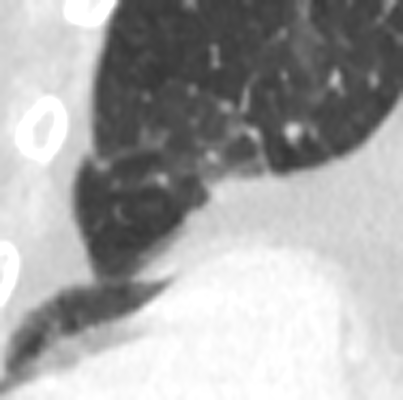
Chest CT, coronal reformatted image, magnified, lung window settings.
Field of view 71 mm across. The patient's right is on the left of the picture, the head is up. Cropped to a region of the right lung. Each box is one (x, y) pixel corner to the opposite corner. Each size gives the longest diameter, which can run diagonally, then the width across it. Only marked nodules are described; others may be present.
- Findings: This plane shows a nodule of about 4 mm in the right lung.
- Position: (287, 124) to (303, 145).